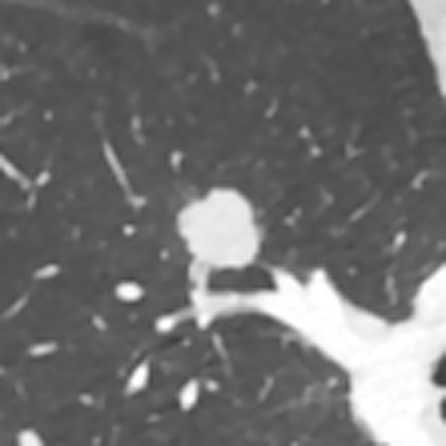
Thoracic CT, targeted axial image, lung window.
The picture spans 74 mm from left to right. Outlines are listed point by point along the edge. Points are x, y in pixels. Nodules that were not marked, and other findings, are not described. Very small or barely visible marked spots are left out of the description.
Findings: There is a solid nodule in the lung, away from the chest wall, measuring about 1.5 x 1.4 cm. Outline: 173,219 173,230 197,267 211,272 251,268 256,219 236,194 223,193.